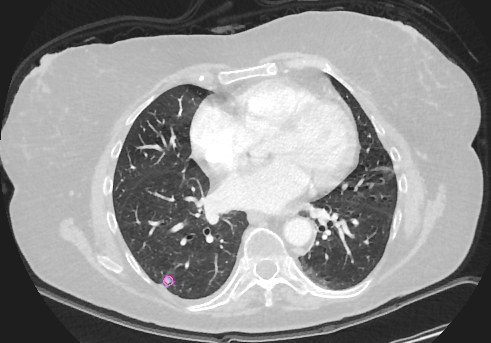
Thoracic CT, contrast-enhanced, axial slice through the lower lungs, lung window.
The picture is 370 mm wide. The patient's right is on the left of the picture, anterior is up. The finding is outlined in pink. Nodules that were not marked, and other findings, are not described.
- Findings: This slice shows a solid pulmonary nodule of about 6 mm in the right lower zone, posteriorly.